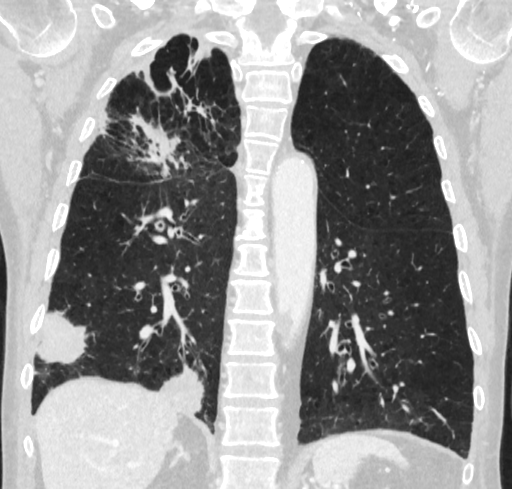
Thoracic CT with intravenous contrast, coronal reformatted image, lung window settings.
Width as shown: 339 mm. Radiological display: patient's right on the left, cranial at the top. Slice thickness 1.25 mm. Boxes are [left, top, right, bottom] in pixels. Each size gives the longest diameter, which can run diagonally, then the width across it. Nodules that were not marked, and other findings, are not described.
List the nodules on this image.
There are two pulmonary lesions on this plane. (1) 3.6 x 3.5 cm solid mass in the right lower lobe, within [36, 311, 84, 361]. (2) Solid mass, 2.9 x 2.8 cm, in the right lower lobe, within [161, 368, 202, 411].